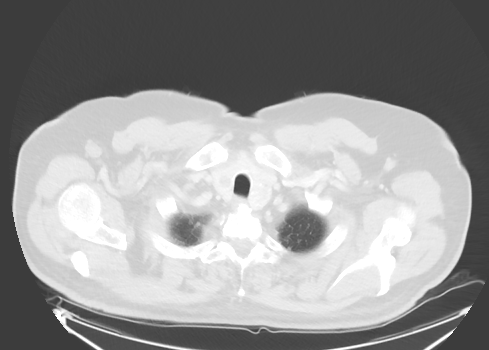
Thoracic CT with intravenous contrast, series of six axial images, cranial to caudal, lung window.
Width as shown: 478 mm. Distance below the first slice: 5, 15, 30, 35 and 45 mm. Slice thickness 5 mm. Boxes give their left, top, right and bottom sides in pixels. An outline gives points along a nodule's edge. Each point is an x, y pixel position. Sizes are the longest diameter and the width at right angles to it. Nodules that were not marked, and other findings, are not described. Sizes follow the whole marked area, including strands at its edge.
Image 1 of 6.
Four nodules are seen on this slice. (1) Lung nodule, 6 x 4 mm, in the right upper lung, close to the pleura, at (191, 221). (2) Lung nodule, 8 x 6 mm, in the right upper zone, against the mediastinum or hilum, within left=193, top=222, right=201, bottom=229. (3) Lung nodule, 6 x 4 mm, in the left upper zone, against the costal pleura, at (289, 248). (4) 5 mm lung nodule in the upper zone of the left lung, close to the pleura, at (299, 240).
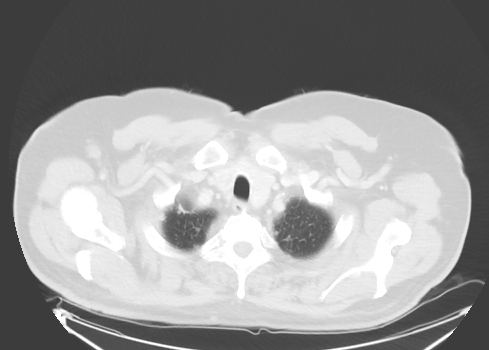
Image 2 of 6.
There are four pulmonary nodules on this slice. (1) Lung nodule, 5 x 3 mm, in the right upper lung, at (179, 212). (2) 5 mm lung nodule in the upper zone of the right lung, posteriorly, at (196, 247). (3) 5 mm lung nodule in the upper zone of the right lung, at (198, 229). (4) 4 mm lung nodule in the left upper lung, abutting the mediastinal or hilar structures, at (276, 233).
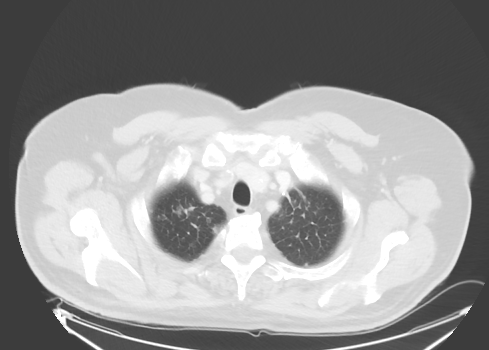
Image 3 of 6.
This slice shows five pulmonary nodules. (1) 8 mm lung nodule in the upper zone of the right lung, within left=175, top=207, right=182, bottom=215. (2) Lung nodule, 8 x 4 mm, in the upper zone of the right lung, within left=187, top=206, right=195, bottom=210. (3) Lung nodule, 6 x 4 mm, in the upper zone of the right lung, surrounded by aerated lung, at (208, 220). (4) 6 x 4 mm lung nodule in the upper zone of the right lung, at (215, 227). (5) 5 mm lung nodule in the upper zone of the left lung, posterior, against the costal pleura, at (307, 264).
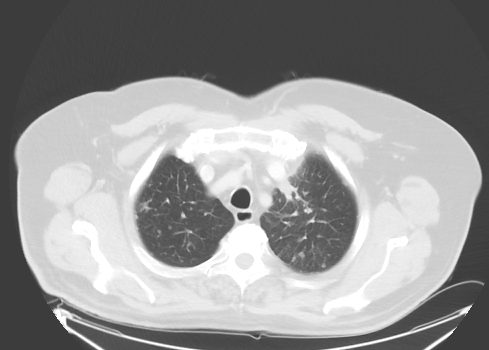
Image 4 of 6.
At least six nodules are seen on this slice. (1) 5 mm lung nodule in the right upper zone, surrounded by aerated lung, at (159, 232). (2) Lung nodule, 4 mm, in the right upper zone, surrounded by aerated lung, at (170, 228). (3) 25 x 15 mm cluster of touching nodules or irregular nodule in the left upper lobe, outline (286, 180) (280, 187) (281, 192) (288, 199) (292, 200) (293, 199) (292, 193) (294, 190) (296, 192) (296, 198) (301, 200) (297, 193) (298, 188) (292, 186). (4) Lung nodule, 7 x 4 mm, in the left upper zone, posteriorly, close to the pleura, at (294, 258). (5) Lung nodule, 6 mm, in the upper zone of the left lung, posterior, within left=299, top=252, right=305, bottom=257. (6) Lung nodule, 5 mm, in the left upper lung, posteriorly, subpleural, at (323, 265).
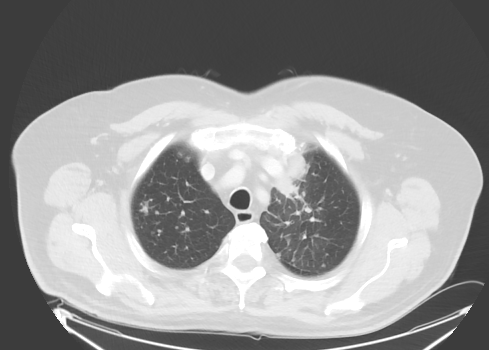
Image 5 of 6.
This slice shows at least six lesions. (1) Lung nodule, 14 x 11 mm, in the right upper lung, subpleural, within left=140, top=201, right=148, bottom=214. (2) 7 x 4 mm lung nodule in the left upper zone, posteriorly, abutting the mediastinal or hilar structures, at (279, 254). (3) Lung nodule, 8 x 4 mm, in the left upper zone, posteriorly, close to the pleura, within left=288, top=257, right=295, bottom=264. (4) Irregular mass or group of merging nodules, 43 x 38 mm, in the left upper lobe, outline (295, 155) (275, 187) (287, 196) (294, 194) (304, 198) (305, 194) (302, 192) (301, 197) (299, 187) (293, 182) (304, 180) (309, 164) (302, 155). (5) Lung nodule, 4 mm, in the left upper zone, posterior, subpleural, at (294, 265). (6) Lung nodule, 5 mm, in the left upper lung, posteriorly, peripheral, at (323, 265).
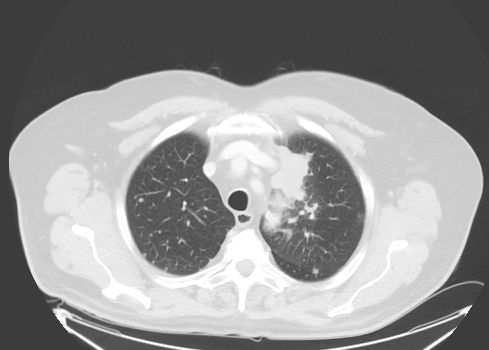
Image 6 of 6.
There are six pulmonary lesions on this slice. (1) Lung nodule, 5 mm, in the upper zone of the right lung, at (140, 200). (2) Lung nodule, 6 x 4 mm, in the right upper zone, posteriorly, in contact with the chest wall pleura, at (144, 254). (3) Lung nodule, 3 mm, in the right upper zone, posteriorly, in contact with the chest wall pleura, at (152, 261). (4) 6 x 4 mm lung nodule in the right upper zone, posteriorly, against the costal pleura, at (166, 268). (5) 92 x 49 mm solid mass in the left upper lobe, abutting the mediastinal or hilar structures, outline (313, 153) (299, 153) (283, 145) (278, 146) (280, 162) (271, 180) (273, 190) (261, 225) (263, 232) (277, 230) (294, 208) (295, 201) (303, 199) (305, 195) (303, 183). (6) Lung nodule, 7 x 5 mm, in the left upper lung, posterior, close to the pleura, at (315, 271).
Conclusion: These slices show multiple lesions in both lungs.